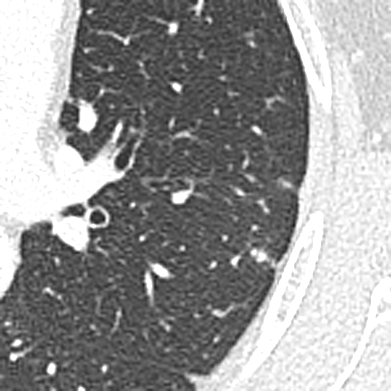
Chest CT, series of seven magnified axial images, cranial to caudal, lung window.
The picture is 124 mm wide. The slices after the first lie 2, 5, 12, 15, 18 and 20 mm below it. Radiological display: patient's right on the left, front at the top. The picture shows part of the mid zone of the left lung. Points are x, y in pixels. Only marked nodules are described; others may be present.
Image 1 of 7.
There is a solid lung nodule in the left mid zone, measuring about 0.7 x 0.5 cm. It is larger on the slices below. Position: (259, 257).
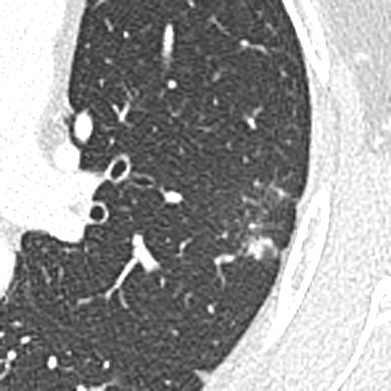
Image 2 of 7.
It measures about 0.8 x 0.6 cm on this slice. It is larger on the slices below. Position: (257, 250).
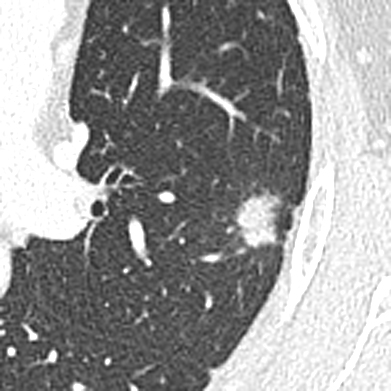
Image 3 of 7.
At this level it is about 1.8 x 1.6 cm. It is dense throughout, with no ground-glass part.
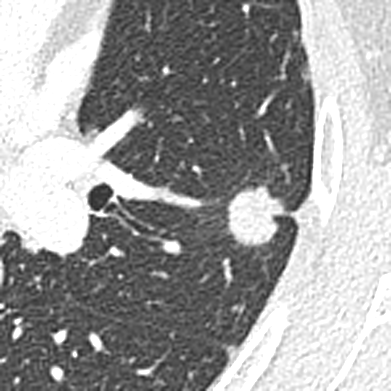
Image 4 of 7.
About 2.0 x 1.7 cm here.
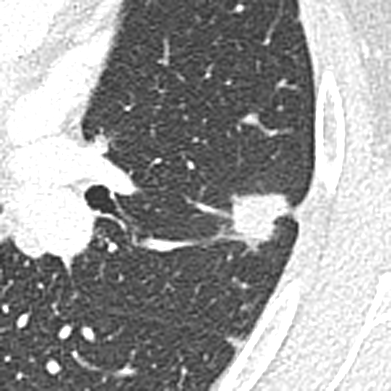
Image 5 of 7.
About 2.0 x 1.7 cm here.
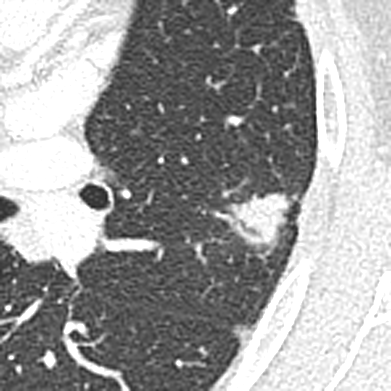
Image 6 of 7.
The lung nodule measures about 1.9 x 1.6 cm here.
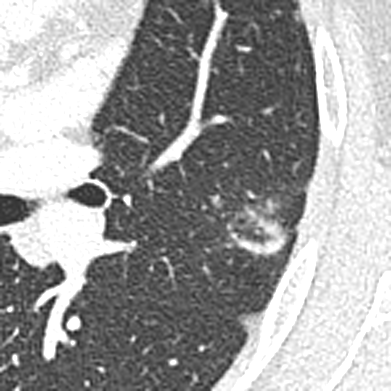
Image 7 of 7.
At this level it is about 1.1 x 0.5 cm. It is larger on the slices above.
Impression: Solid lung nodule in the left mid lung. It is 2.0 x 1.7 cm at its widest and spans 22 mm craniocaudally.